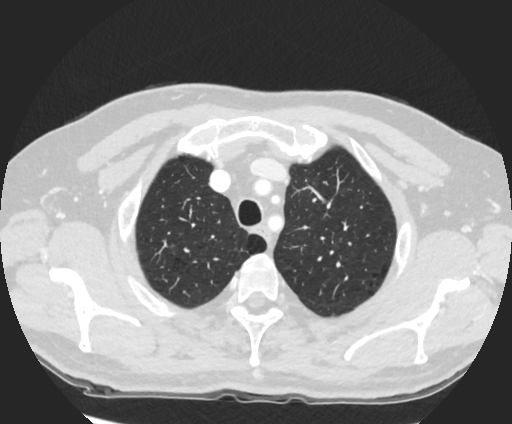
CT of the chest, series of four axial images, cranial to caudal, lung window (level -500, width 1500 HU).
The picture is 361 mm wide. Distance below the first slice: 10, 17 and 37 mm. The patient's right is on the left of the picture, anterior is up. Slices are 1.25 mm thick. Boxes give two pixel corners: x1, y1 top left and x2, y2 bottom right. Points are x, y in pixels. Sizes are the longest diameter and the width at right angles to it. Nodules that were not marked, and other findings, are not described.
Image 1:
No nodule is recorded at this level.
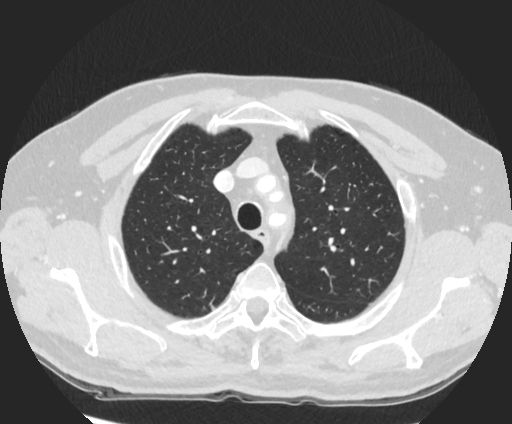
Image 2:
No nodule is marked on this slice.
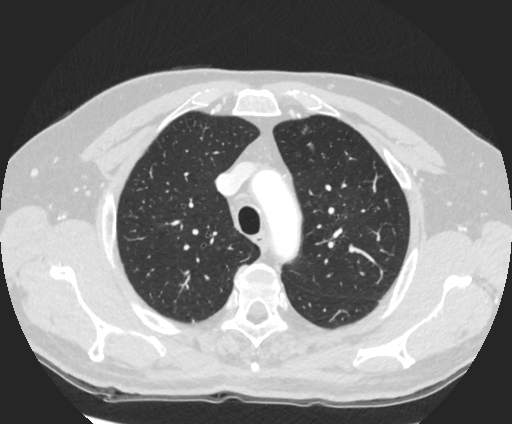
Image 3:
This slice shows a nodule of about 4 mm in the left upper lung, anterior, surrounded by aerated lung. Location on the image: (313, 147).
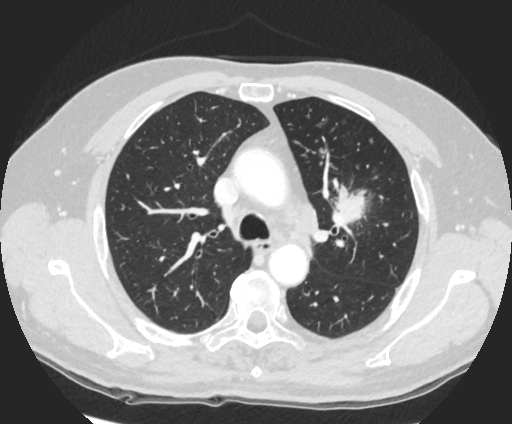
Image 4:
A solid nodule is seen in the left lung; it measures about 29 by 23 mm on this slice. Position: x1=339 y1=184 x2=367 y2=223.
Impression: These slices show multiple nodules in the left lung.